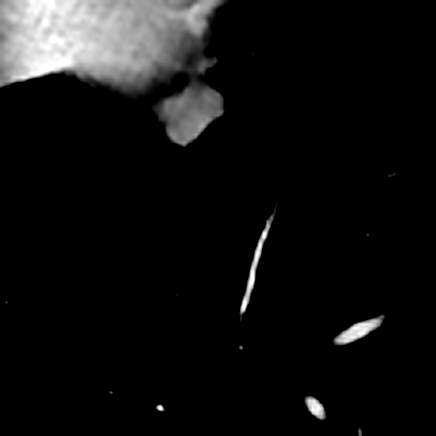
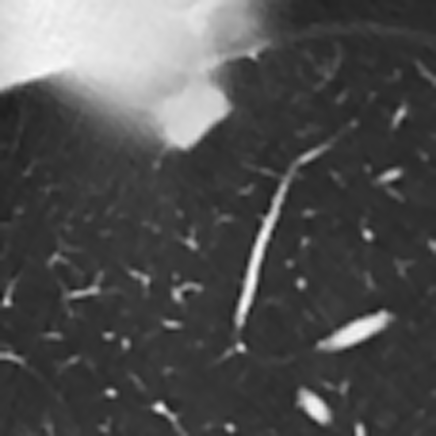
CT of the lungs, targeted transverse slice, mediastinal window, then lung window.
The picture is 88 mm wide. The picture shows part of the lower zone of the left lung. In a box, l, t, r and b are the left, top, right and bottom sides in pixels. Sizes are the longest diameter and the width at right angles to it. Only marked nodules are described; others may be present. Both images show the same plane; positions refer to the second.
FINDINGS: This slice shows a solid nodule of about 1.6 x 1.3 cm in the left lower zone. It is of uniform soft-tissue density and hides the vessels within it. Position: l=157, t=80, r=232, b=152.
Impression: Lower zone of the left lung: solid nodule, 1.6 cm.